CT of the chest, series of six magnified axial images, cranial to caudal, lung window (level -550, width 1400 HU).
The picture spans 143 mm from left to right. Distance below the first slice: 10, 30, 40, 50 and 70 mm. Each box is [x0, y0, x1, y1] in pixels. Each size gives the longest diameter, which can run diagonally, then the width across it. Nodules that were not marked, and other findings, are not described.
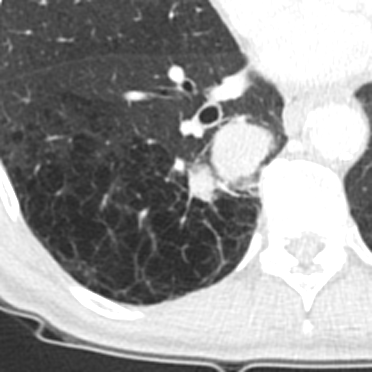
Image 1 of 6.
Solid mass in the lung, about 2.5 x 2.2 cm. Its bounding box is [214, 123, 274, 182].
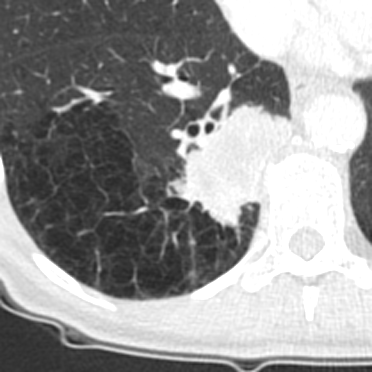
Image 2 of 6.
The mass measures about 5.0 x 3.6 cm here. Its bounding box is [182, 107, 291, 225].
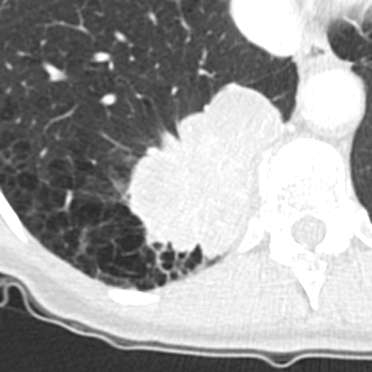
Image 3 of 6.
The mass measures about 7.3 x 4.7 cm here. It is dense throughout, with no ground-glass part. It lies within [132, 85, 286, 257].
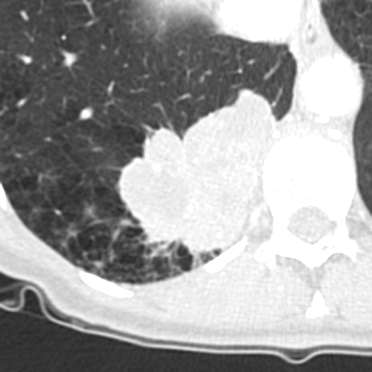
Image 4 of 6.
About 7.0 x 5.1 cm here. Position: [121, 89, 278, 254].
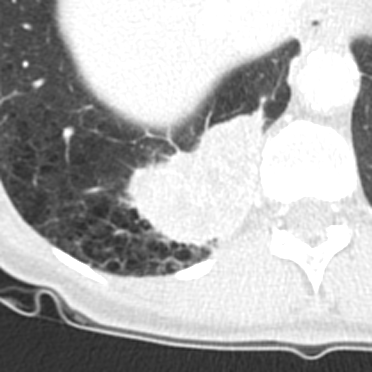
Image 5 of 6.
The mass measures about 6.2 x 4.7 cm here. Its bounding box is [125, 109, 262, 246].
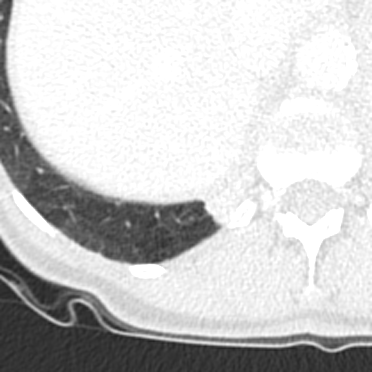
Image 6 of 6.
It measures about 3.2 x 1.8 cm on this slice. It lies within [201, 148, 255, 225].
Impression: Solid mass in the lung, up to 7.3 cm on these images.